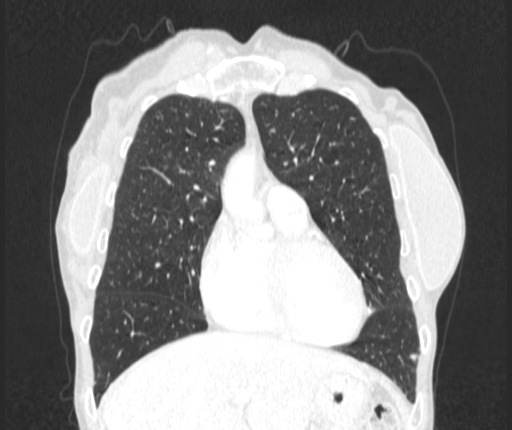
CT of the chest, coronal reformat, lung window settings.
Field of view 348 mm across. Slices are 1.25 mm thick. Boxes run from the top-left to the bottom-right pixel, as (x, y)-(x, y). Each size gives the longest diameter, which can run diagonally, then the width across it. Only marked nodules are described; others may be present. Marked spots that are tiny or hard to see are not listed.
A nodule is seen in the left lower zone; it measures about 6 mm on this plane. Location on the image: (410, 353)-(418, 359).